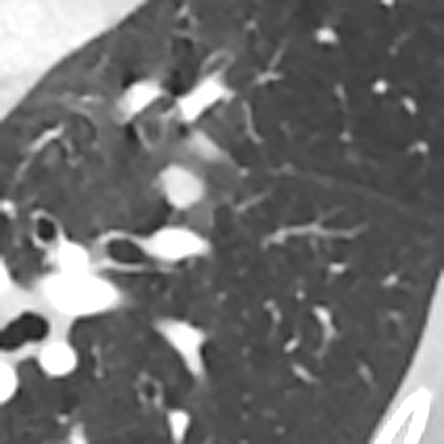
CT of the lungs, enlarged axial image, lung window (level -500, width 1500 HU).
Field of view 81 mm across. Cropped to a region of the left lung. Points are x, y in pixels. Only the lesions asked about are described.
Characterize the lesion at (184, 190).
Solid nodule in the left lung, about 9 by 7 mm.
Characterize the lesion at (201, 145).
Solid nodule in the left lung, about 9 by 5 mm.